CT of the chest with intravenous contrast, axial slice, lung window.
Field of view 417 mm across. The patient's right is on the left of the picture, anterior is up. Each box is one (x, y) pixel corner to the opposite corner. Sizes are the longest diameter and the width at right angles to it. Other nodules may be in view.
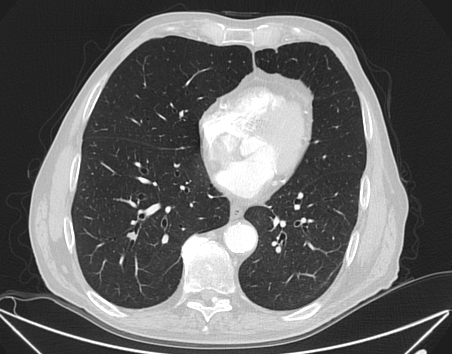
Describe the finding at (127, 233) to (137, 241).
Solid lung nodule in the lower zone of the right lung, posterior, away from the chest wall, about 0.9 x 0.8 cm. It is of uniform soft-tissue density and hides the vessels within it.